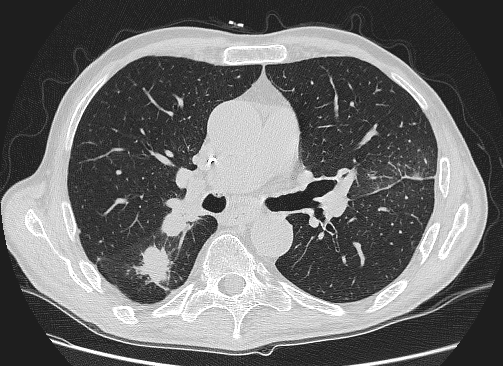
CT of the chest, axial image, lung window (level -450, width 1500 HU).
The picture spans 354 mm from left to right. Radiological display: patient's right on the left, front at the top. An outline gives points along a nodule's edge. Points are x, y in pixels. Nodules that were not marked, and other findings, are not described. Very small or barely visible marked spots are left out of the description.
This slice shows at least two nodules. (1) Solid lung nodule, 30 x 26 mm, in the right mid zone, posteriorly, outline 154,243 141,254 142,265 134,269 139,277 150,277 145,280 146,284 158,285 168,279 169,259 162,247 159,251. (2) 19 x 16 mm solid lung nodule in the mid zone of the right lung, posteriorly, outline 176,211 170,213 164,219 162,225 163,231 170,236 176,236 185,226 185,217.